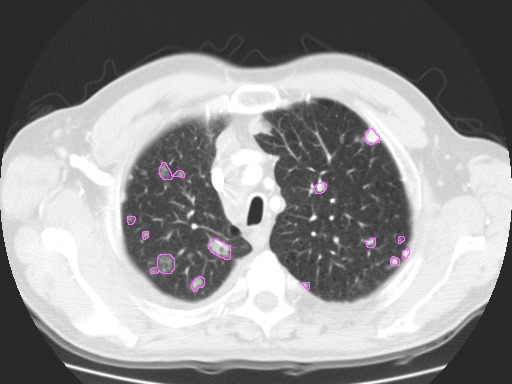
Thoracic CT, contrast-enhanced, transverse slice, lung window settings.
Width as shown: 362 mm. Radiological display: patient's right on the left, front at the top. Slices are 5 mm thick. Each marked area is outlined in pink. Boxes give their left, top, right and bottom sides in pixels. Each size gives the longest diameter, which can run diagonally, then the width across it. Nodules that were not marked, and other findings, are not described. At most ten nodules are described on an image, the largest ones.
Findings: This slice shows many nodules. (1) 5 mm pulmonary nodule in the right apical lung, subpleural, within left=128, top=217, right=134, bottom=223. (2) 18 by 14 mm pulmonary nodule in the right upper lung, posterior, within left=151, top=255, right=173, bottom=272. (3) Pulmonary nodule, 12 by 7 mm, in the right apical lung, anteriorly, within left=160, top=163, right=171, bottom=178. (4) Pulmonary nodule, 6 by 4 mm, in the right apical lung, surrounded by aerated lung, within left=174, top=171, right=183, bottom=176. (5) Pulmonary nodule, 10 by 7 mm, in the apical zone of the right lung, posteriorly, close to the pleura, within left=192, top=277, right=203, bottom=290. (6) Pulmonary nodule, 17 by 12 mm, in the apical zone of the right lung, within left=209, top=240, right=229, bottom=258. (7) 8 by 6 mm pulmonary nodule in the upper zone of the left lung, away from the chest wall, within left=315, top=183, right=325, bottom=192. (8) 10 by 8 mm pulmonary nodule in the left upper zone, anteriorly, abutting the pleura, within left=366, top=129, right=378, bottom=143. (9) Pulmonary nodule, 6 mm, in the left upper zone, within left=367, top=239, right=374, bottom=246. (10) Pulmonary nodule, 6 mm, in the upper zone of the left lung, posteriorly, abutting the pleura, within left=391, top=257, right=398, bottom=264.
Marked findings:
Multiple pulmonary nodules in both lungs, up to 18 mm here.